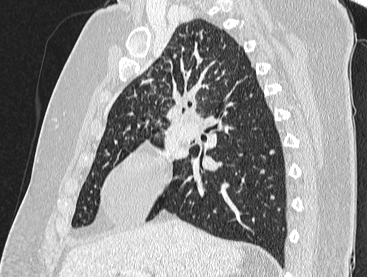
CT of the lungs with intravenous contrast, sagittal reconstruction, lung window (level -450, width 1500 HU).
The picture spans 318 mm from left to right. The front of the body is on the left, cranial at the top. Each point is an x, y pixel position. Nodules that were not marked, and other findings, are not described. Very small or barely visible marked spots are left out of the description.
FINDINGS: At least three nodules are seen on this plane. (1) Nodule, 5 mm, in the lower lung, posterior, at (261, 171). (2) 6 mm nodule, posteriorly, at (272, 152). (3) 5 mm nodule, posterior, at (272, 197).
Impression: Multiple pulmonary nodules, up to 6 mm here.